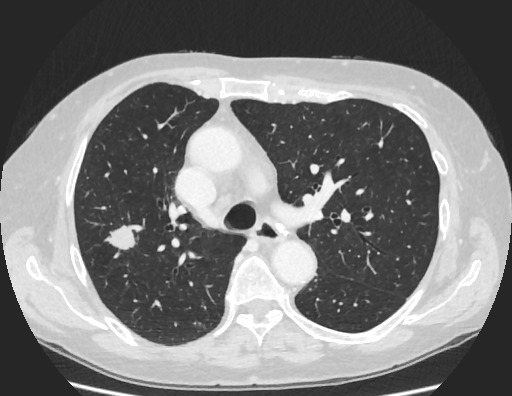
Chest CT with intravenous contrast, an overview slice, then enlarged views.
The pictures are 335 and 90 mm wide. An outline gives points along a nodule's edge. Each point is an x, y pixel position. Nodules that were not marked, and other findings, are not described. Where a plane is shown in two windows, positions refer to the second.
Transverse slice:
There is a solid lung nodule in the right lung, away from the chest wall, measuring about 2.1 x 1.7 cm. Its outline runs through (109, 231) (109, 235) (103, 241) (107, 242) (122, 251) (133, 248) (135, 240) (130, 227) (122, 226) (115, 230).
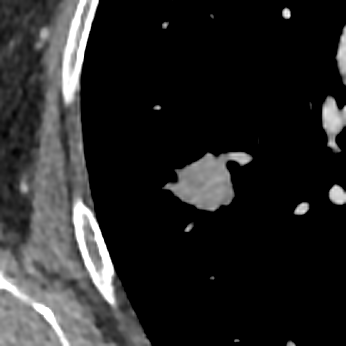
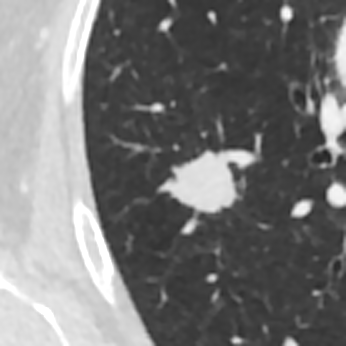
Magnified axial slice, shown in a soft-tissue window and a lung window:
It measures about 2.1 x 1.7 cm on this slice. On the soft-tissue window it remains visible, about 40 HU. Its edge follows (171, 166) (170, 176) (156, 191) (158, 194) (167, 195) (204, 217) (214, 217) (232, 209) (237, 189) (224, 156) (204, 153) (186, 163).
Summary: Solid lung nodule in the right lung, up to 2.1 cm on these images.